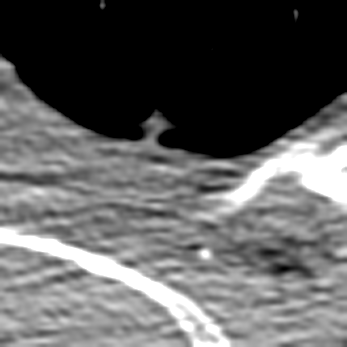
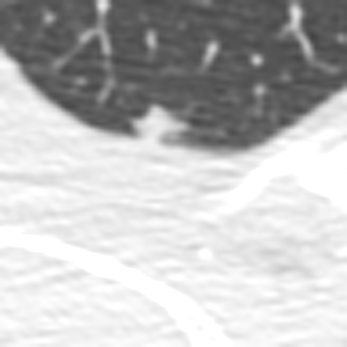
CT of the chest, axial image, magnified, shown in a soft-tissue window and a lung window.
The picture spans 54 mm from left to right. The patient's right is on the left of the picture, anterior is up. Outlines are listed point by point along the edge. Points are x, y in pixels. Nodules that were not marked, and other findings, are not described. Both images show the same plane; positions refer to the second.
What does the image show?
A lung nodule is seen in the lung, against the costal pleura; it measures about 0.6 x 0.4 cm on this slice.
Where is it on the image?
Outline: 176,116 159,110 145,119 144,132 167,134 176,129.